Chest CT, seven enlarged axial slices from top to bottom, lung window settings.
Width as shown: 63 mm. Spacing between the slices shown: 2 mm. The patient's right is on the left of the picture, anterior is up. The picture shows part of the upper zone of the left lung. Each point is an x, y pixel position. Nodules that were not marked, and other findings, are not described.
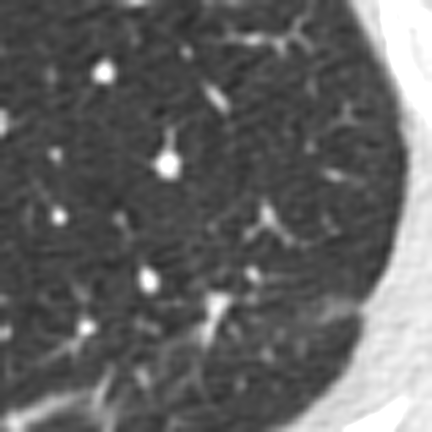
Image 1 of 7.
A solid pulmonary nodule is seen in the left upper lung; it measures about 0.5 x 0.3 cm on this slice. Location on the image: (221, 303).
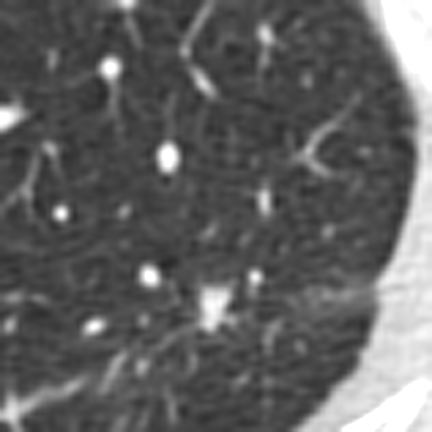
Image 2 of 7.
This slice shows a solid pulmonary nodule of about 0.7 x 0.4 cm in the left upper lung. It lies at (217, 302).
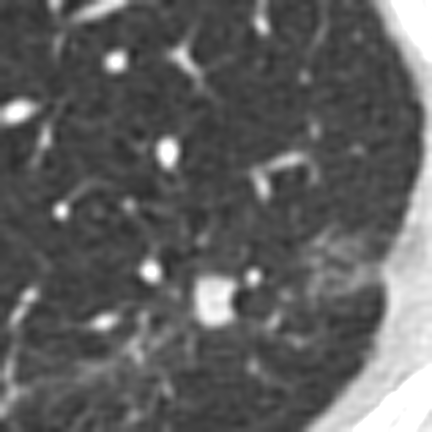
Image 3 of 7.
There is a solid pulmonary nodule in the left upper zone, measuring about 0.8 x 0.7 cm. Position: (218, 300).
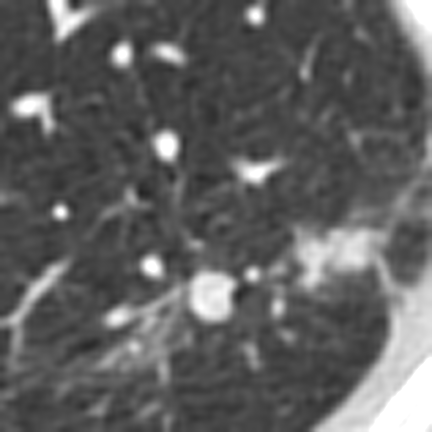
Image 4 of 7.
This slice shows two pulmonary nodules. (1) 0.8 x 0.7 cm solid pulmonary nodule in the left upper zone, at (214, 297). (2) Pulmonary nodule, 1.4 x 0.8 cm, in the left lung, at (347, 254).
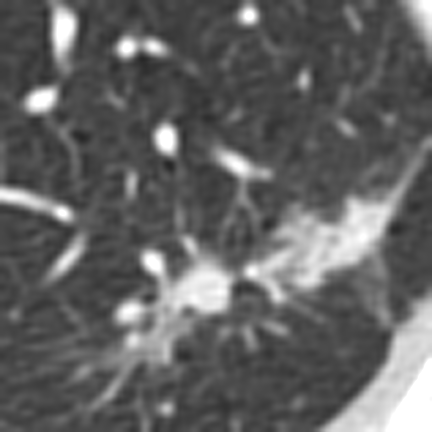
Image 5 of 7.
This slice shows two pulmonary nodules. (1) Solid pulmonary nodule, 0.9 x 0.8 cm, in the upper zone of the left lung, at (211, 293). (2) Pulmonary nodule, 2.0 x 1.0 cm, in the left lung, close to the pleura, at (316, 250).
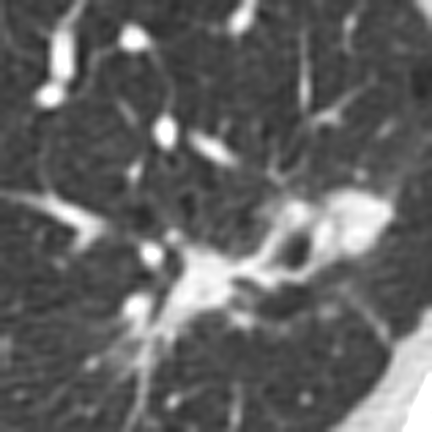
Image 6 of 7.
There are two pulmonary nodules on this slice. (1) 1.4 x 0.9 cm solid pulmonary nodule in the left upper lung, surrounded by aerated lung, at (209, 289). (2) 1.4 x 0.9 cm pulmonary nodule in the left lung, at (354, 227).
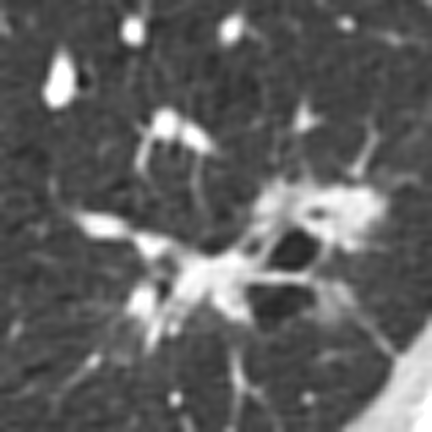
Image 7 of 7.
Two nodules are seen on this slice. (1) Solid pulmonary nodule, 1.2 x 1.0 cm, in the upper zone of the left lung, away from the chest wall, at (225, 283). (2) Pulmonary nodule, 1.1 x 1.0 cm, in the left lung, at (355, 215).
Summary: These slices show two nodules in the left lung.